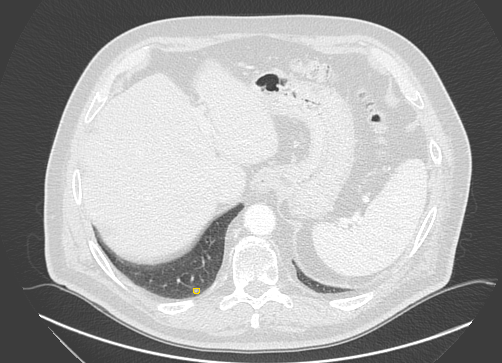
Thoracic CT, contrast-enhanced, axial image, lung window (level -600, width 1600 HU).
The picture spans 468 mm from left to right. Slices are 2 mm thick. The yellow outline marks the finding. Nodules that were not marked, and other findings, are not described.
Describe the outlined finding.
This slice shows a nodule of about 5 mm in the right basal lung, posterior.